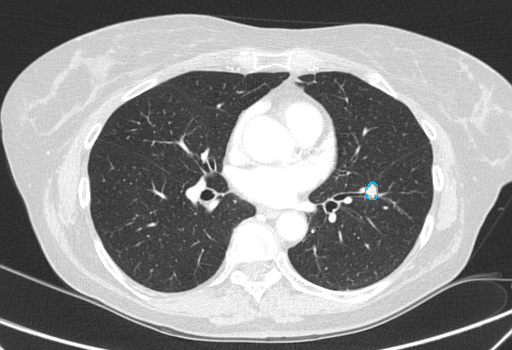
Chest CT, contrast-enhanced, transverse slice, lung window settings.
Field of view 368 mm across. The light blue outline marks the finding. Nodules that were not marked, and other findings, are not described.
- Findings: Solid lung nodule in the left lung, about 1.1 x 0.8 cm.